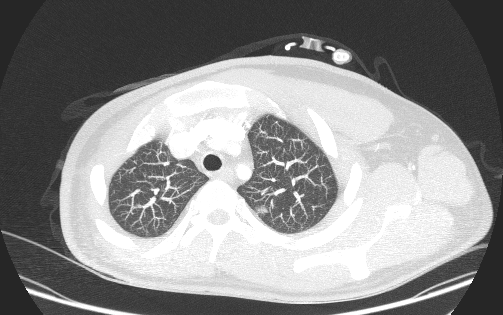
Chest CT with intravenous contrast, axial MIP over 11 mm, lung window settings.
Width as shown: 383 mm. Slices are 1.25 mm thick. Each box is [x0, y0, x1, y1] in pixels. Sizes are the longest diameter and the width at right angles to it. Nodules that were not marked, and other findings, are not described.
On this image: There is a lung nodule in the upper zone of the left lung, posterior, measuring about 12 x 9 mm. Location on the image: [253, 205, 268, 216].
Conclusion: Lung nodule in the left upper zone, 12 mm.